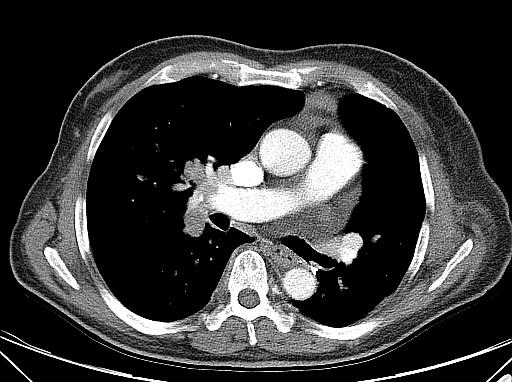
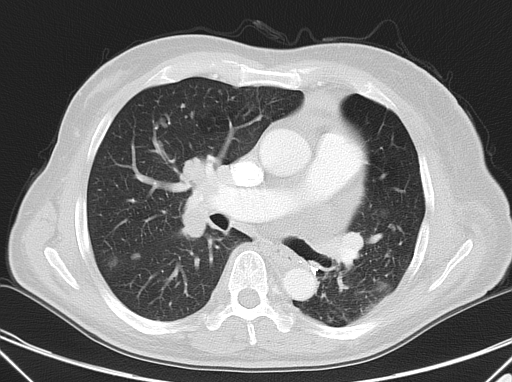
CT of the lungs with intravenous contrast, transverse slice, mediastinal window, then lung window.
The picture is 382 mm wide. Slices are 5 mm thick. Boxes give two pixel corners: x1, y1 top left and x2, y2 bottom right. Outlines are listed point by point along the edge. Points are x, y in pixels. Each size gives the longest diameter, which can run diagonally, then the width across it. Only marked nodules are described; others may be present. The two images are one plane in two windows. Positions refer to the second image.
Findings: This slice shows three pulmonary nodules. (1) 8 x 6 mm nodule in the right lung, posterior, close to the pleura, within x1=109 y1=258 x2=118 y2=266. (2) 10 x 6 mm nodule in the right lung, posteriorly, surrounded by aerated lung, within x1=129 y1=252 x2=140 y2=259. (3) Solid nodule, 17 x 16 mm, in the right lung, outline 191,159 185,165 184,173 190,179 198,179 204,173 203,164 199,159.
IMPRESSION: Multiple pulmonary nodules in the right lung, up to 17 mm here.